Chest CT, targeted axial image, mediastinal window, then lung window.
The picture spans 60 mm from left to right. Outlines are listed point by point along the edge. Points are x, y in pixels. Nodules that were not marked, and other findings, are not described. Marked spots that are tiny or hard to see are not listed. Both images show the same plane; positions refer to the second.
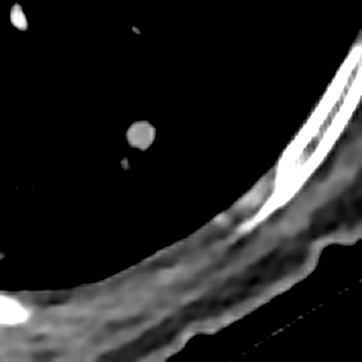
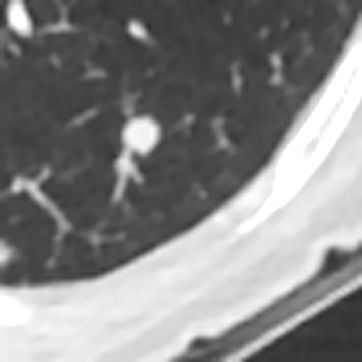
Description: Solid nodule in the lung, about 6 mm. Outline: 137,122 126,133 126,147 145,154 161,144 162,134 151,122.
Impression: Solid nodule in the lung, 6 mm in average diameter.